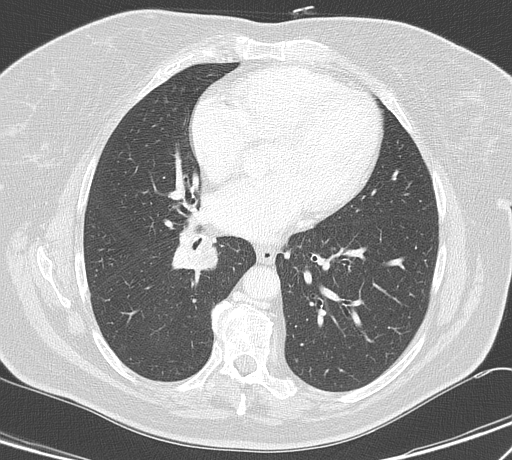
CT of the chest, six axial slices from top to bottom, lung window.
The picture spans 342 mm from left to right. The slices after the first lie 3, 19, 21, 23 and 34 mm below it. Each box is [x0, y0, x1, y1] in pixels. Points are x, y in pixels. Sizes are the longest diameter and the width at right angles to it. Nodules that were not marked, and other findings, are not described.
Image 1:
A nodule is seen in the right lung, posteriorly, surrounded by aerated lung; it measures about 3 mm on this slice. Position: (194, 301).
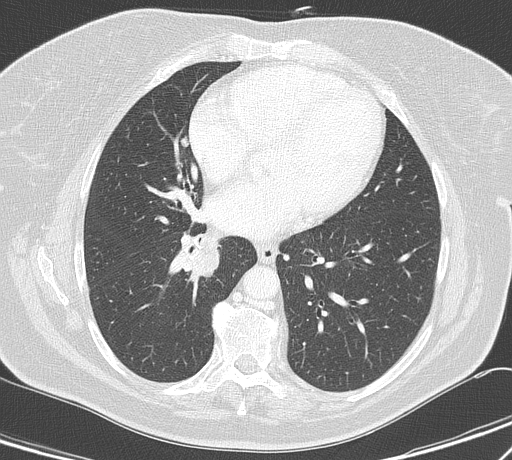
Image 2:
Nodule in the right lung, anteriorly, about 8 by 6 mm. It lies within [181, 137, 189, 148].
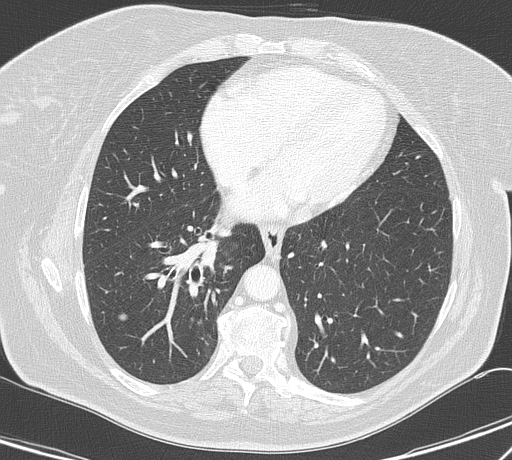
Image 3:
There is a solid nodule in the right lower lobe, posteriorly, measuring about 7 mm. It is larger on the slices below. Position: [119, 314, 128, 322].
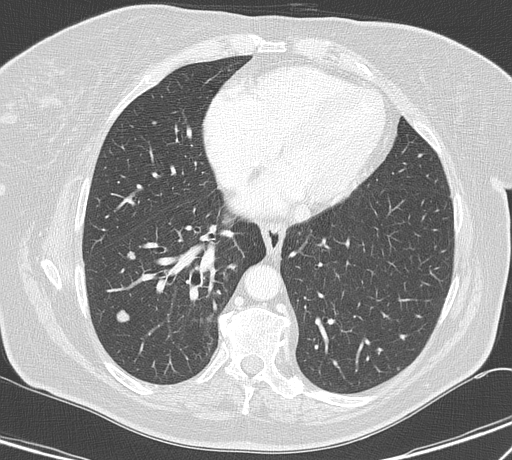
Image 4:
Three nodules are seen on this slice. (1) 10 by 10 mm solid nodule in the right lower lobe, posterior, away from the chest wall, within [116, 309, 130, 323]. (2) 6 mm nodule in the right lower zone, surrounded by aerated lung, within [127, 251, 135, 259]. (3) Nodule, 3 mm, in the right lower zone, anterior, at (154, 124).
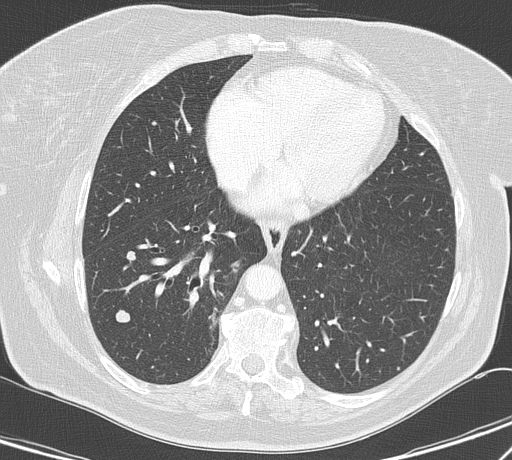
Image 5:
Three nodules are seen on this slice. (1) 11 by 10 mm solid nodule in the right lower lobe, posterior, surrounded by aerated lung, within [116, 310, 130, 324]. (2) 7 mm nodule in the lower zone of the right lung, away from the chest wall, within [127, 251, 136, 261]. (3) 4 mm nodule in the right lower lung, anteriorly, surrounded by aerated lung, at (153, 124).
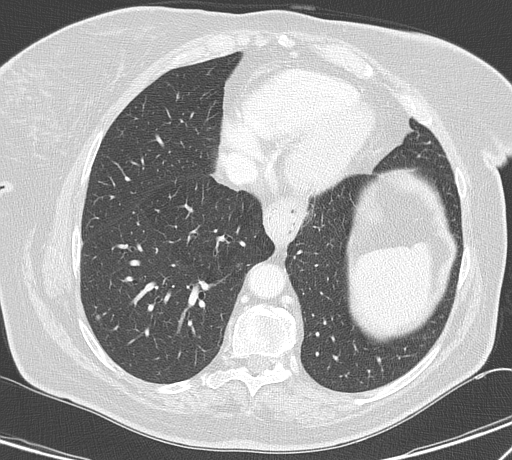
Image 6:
A nodule is seen in the right lower lung, posteriorly; it measures about 4 mm on this slice. It is larger on the slices below. Location on the image: (98, 316).
IMPRESSION: These slices show multiple nodules in the right lung.